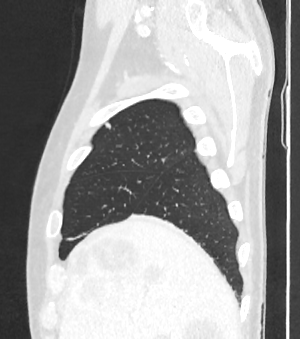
Thoracic CT, contrast-enhanced, sagittal reformat, lung window (level -550, width 1400 HU).
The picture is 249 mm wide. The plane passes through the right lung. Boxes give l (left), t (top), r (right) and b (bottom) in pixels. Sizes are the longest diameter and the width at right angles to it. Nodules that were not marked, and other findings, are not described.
FINDINGS: A nodule is seen in the upper zone of the right lung, anteriorly; it measures about 7 mm on this plane. Its bounding box is l=105, t=122, r=111, b=129.
Conclusion: Upper zone of the right lung: nodule, 7 mm.